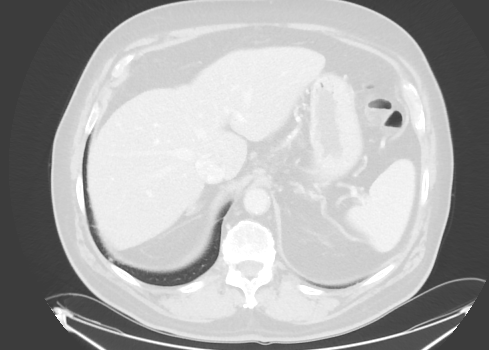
CT of the chest with intravenous contrast, transverse slice, lung window settings.
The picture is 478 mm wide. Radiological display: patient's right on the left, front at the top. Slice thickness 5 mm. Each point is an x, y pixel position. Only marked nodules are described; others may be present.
An ovoid nodule is seen in the lower zone of the right lung, posteriorly; it measures about 0.8 x 0.5 cm on this slice. It lies at (111, 259).